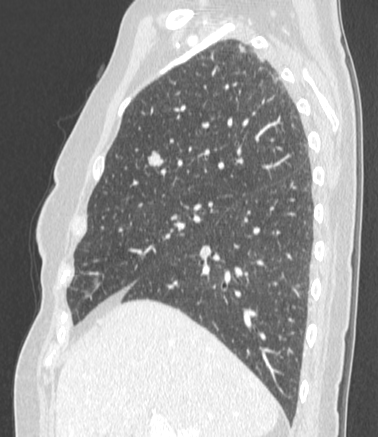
Thoracic CT, sagittal reconstruction, lung window.
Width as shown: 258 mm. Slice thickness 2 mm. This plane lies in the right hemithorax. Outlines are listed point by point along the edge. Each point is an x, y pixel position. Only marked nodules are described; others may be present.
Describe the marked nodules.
Two nodules are seen on this plane. (1) 12 x 10 mm solid nodule in the right lung, anteriorly, outline 148,157 149,164 163,164 160,154 155,151 152,152. (2) Nodule, 4 mm, in the mid zone of the right lung, at (175, 217).